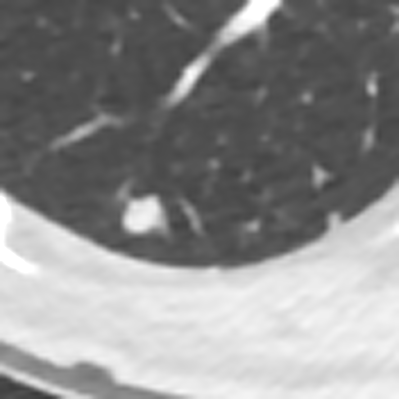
CT of the lungs, enlarged transverse slice, lung window settings.
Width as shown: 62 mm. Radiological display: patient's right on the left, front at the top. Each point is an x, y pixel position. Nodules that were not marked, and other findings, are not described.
Findings: Solid nodule in the lung, about 6 by 4 mm. Position: (141, 215).